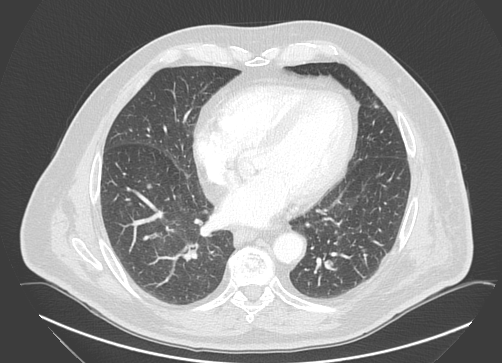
CT of the chest, contrast-enhanced, seven axial slices from top to bottom, lung window (level -600, width 1600 HU).
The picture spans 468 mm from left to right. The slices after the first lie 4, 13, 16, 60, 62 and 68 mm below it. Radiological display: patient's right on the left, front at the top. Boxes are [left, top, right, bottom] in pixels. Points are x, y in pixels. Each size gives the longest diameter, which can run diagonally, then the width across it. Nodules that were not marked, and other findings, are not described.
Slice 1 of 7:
Lung nodule in the right lung, about 5 mm. It lies at (149, 186).
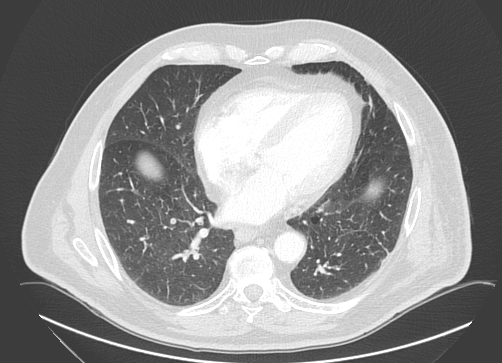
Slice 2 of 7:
Two nodules are seen on this slice. (1) Lung nodule, 6 mm, in the right lower lung, away from the chest wall, at (173, 221). (2) Lung nodule, 5 mm, in the right lower zone, anteriorly, surrounded by aerated lung, at (178, 127).
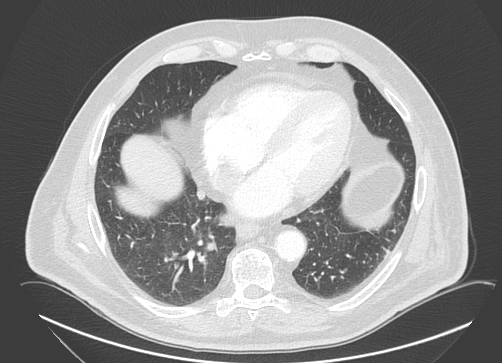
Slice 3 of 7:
Two nodules are seen on this slice. (1) Solid lung nodule, 12 x 8 mm, in the lower zone of the right lung, within [197, 189, 205, 201]. (2) Solid lung nodule, 8 mm, in the right lower lobe, posterior, surrounded by aerated lung, within [208, 243, 215, 250].
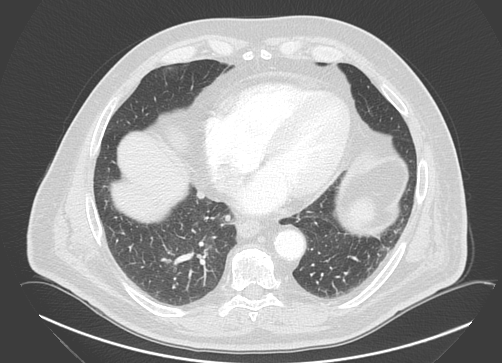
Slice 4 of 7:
This slice shows two pulmonary nodules. (1) Solid lung nodule, 9 x 6 mm, in the right lower lung, within [197, 190, 204, 199]. (2) Lung nodule, 6 mm, in the right lower lung, at (228, 218).
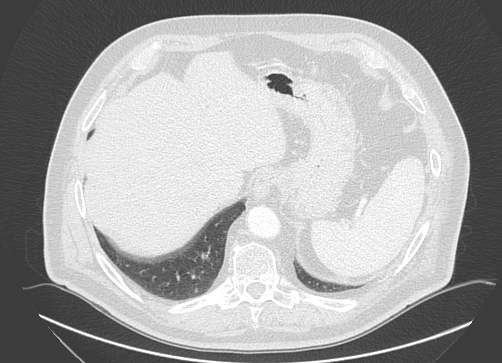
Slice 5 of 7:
There is a lung nodule in the right lower lung, posterior, measuring about 4 x 2 mm. Position: (197, 288).
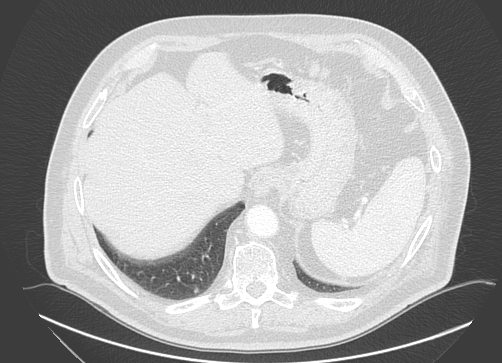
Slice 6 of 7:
A lung nodule is seen in the right lower zone, posteriorly; it measures about 5 mm on this slice. Location on the image: (197, 290).
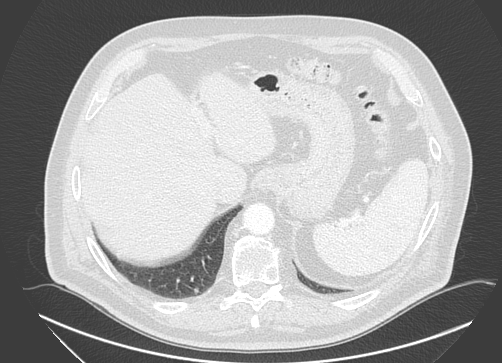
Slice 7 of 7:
This slice shows a lung nodule of about 6 mm in the right lower zone, posterior, abutting the pleura. Location on the image: (196, 290).
Conclusion: These slices show multiple nodules in the right lung.